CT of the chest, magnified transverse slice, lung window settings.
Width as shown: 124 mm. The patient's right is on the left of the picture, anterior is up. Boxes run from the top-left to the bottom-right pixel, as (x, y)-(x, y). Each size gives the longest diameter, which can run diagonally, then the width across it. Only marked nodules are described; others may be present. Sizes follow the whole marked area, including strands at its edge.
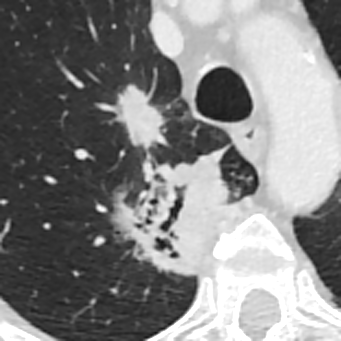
FINDINGS: At least two lesions are seen on this slice. (1) 24 x 14 mm solid nodule, against the mediastinum or hilum, within (120, 85)-(161, 149). (2) 51 x 38 mm group of merging nodules or irregular mass, abutting the mediastinal or hilar structures, within (118, 147)-(235, 277).
Impression: Multiple pulmonary lesions, up to 51 mm here.